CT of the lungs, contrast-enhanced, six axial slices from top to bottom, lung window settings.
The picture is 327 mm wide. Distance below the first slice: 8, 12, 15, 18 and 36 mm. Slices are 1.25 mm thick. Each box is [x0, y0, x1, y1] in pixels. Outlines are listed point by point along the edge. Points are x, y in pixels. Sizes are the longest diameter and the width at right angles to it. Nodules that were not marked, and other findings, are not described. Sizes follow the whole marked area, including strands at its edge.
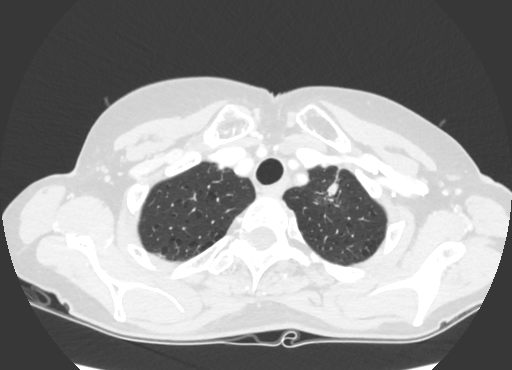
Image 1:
Solid nodule in the left upper lobe, about 8 by 6 mm. It lies within [328, 184, 338, 194].
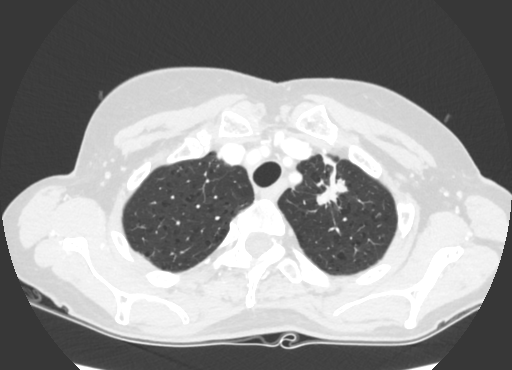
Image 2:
There is a solid mass in the left upper lobe, measuring about 32 by 19 mm. It is dense throughout, with no ground-glass part. Its outline runs through 325,156 324,162 334,171 331,185 317,196 320,206 330,200 335,203 336,193 347,190 340,179 335,182 336,165.
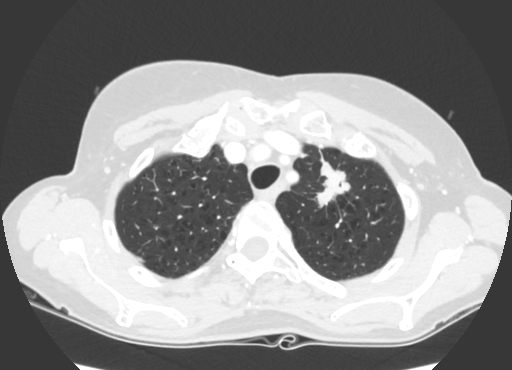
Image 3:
This slice shows an irregular solid mass of about 34 by 20 mm in the left upper lobe. Its outline runs through 321,155 321,174 329,180 323,183 327,186 325,191 318,194 320,206 323,207 332,195 347,190 349,184 344,182 345,175 335,172.
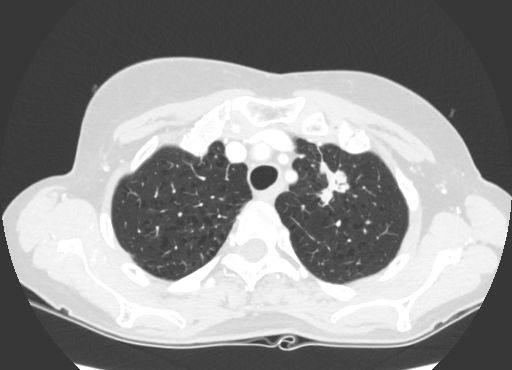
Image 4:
Irregularly shaped solid nodule in the left upper lobe, about 27 by 20 mm. Its outline runs through 322,162 321,172 326,174 329,186 321,191 322,194 318,194 326,204 332,198 333,190 344,192 349,187 341,172 333,173.
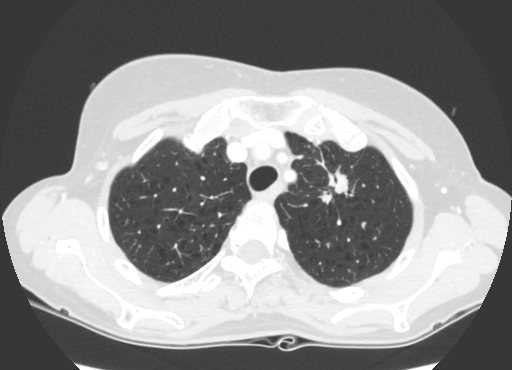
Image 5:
There are two pulmonary nodules on this slice. (1) 8 mm solid nodule in the left upper lobe, within [320, 193, 331, 202]. (2) Solid nodule, 17 by 13 mm, in the left upper lobe, within [329, 168, 348, 194].
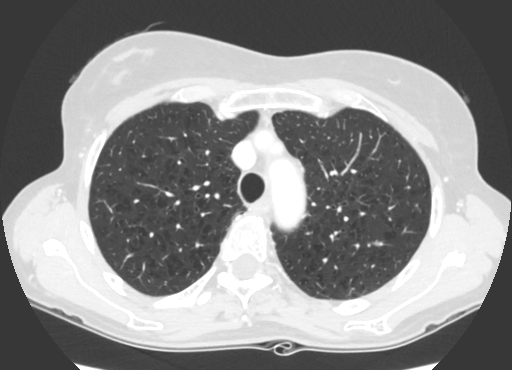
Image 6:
No nodule is marked on this slice.
Impression: Multiple pulmonary lesions in the left lung.